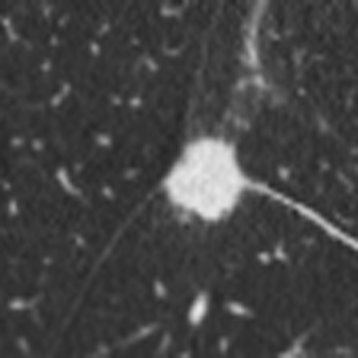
Thoracic CT, sagittal reconstruction, magnified, lung window.
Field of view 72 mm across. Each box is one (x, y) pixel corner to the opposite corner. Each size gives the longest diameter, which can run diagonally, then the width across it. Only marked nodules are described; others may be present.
Description: This plane shows a solid nodule of about 14 by 14 mm in the lung. Position: (173, 144) to (242, 213).
Conclusion: 14 mm solid nodule in the lung.